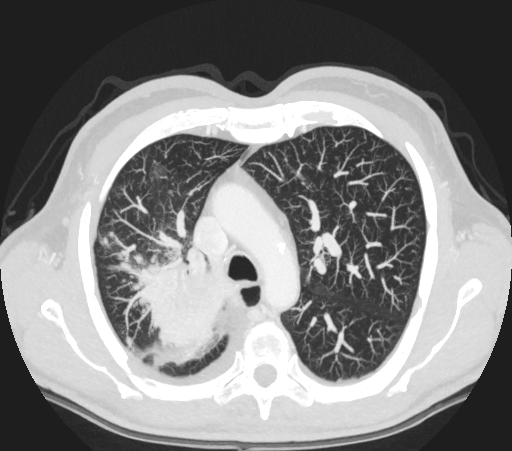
CT of the lungs with intravenous contrast, axial maximum intensity projection, 10 mm slab, lung window settings.
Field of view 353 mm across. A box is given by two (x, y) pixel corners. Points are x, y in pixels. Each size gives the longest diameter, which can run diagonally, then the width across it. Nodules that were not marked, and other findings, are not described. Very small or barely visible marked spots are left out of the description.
At least four lesions are seen on this projection. (1) 7 by 4 mm nodule in the right upper lung, within (103, 238)-(109, 247). (2) 10 by 5 mm nodule in the right upper lung, posterior, within (126, 335)-(132, 348). (3) 6 by 3 mm nodule in the upper zone of the right lung, posterior, at (144, 310). (4) Solid mass, 75 by 69 mm, in the right upper lobe, within (131, 262)-(230, 361).